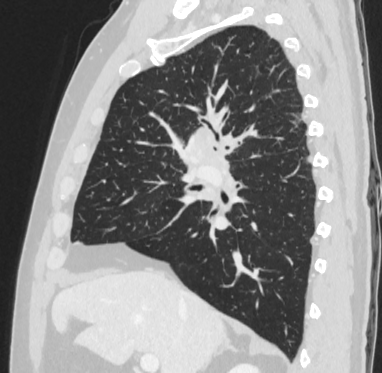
Thoracic CT, sagittal reformatted image, lung window settings.
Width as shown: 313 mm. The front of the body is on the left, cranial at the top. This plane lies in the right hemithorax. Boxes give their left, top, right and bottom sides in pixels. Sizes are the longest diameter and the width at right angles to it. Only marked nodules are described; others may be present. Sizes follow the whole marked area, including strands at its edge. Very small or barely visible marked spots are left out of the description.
- Findings: Lobulated or irregular solid lung mass in the right lung, about 44 x 38 mm.
- Position: It lies within left=184, top=128, right=235, bottom=168.